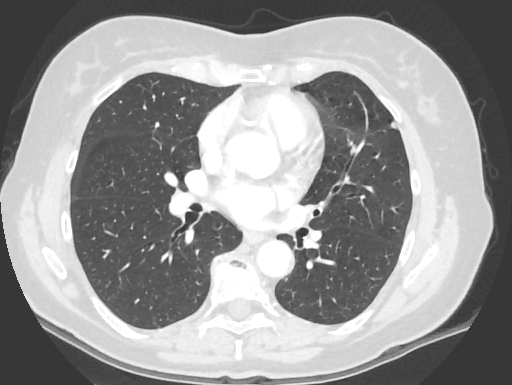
CT of the lungs, series of four axial images, cranial to caudal, lung window.
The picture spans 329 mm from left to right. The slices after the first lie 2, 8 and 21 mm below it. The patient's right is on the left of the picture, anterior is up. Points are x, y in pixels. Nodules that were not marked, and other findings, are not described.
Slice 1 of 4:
There is a nodule in the mid zone of the left lung, anteriorly, against the costal pleura, measuring about 0.6 x 0.4 cm. Location on the image: (393, 124).
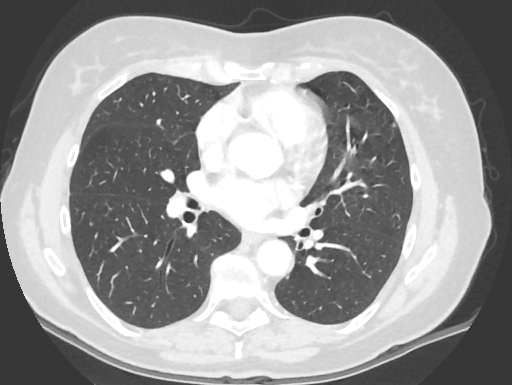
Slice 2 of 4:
Nodule in the left mid lung, anteriorly, about 0.3 x 0.3 cm. It is larger on the slices above. It lies at (394, 124).
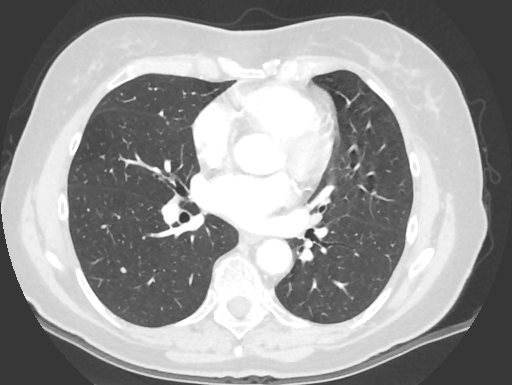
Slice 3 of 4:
A nodule is seen in the right mid lung, posteriorly, surrounded by aerated lung; it measures about 0.5 x 0.4 cm on this slice. It lies at (123, 269).
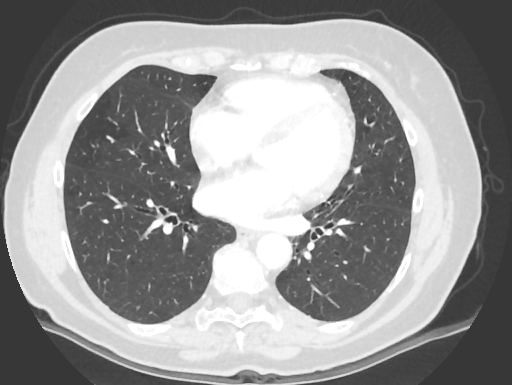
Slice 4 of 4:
No nodule is recorded at this level.
Conclusion: Two nodules are seen on these slices, one in each lung.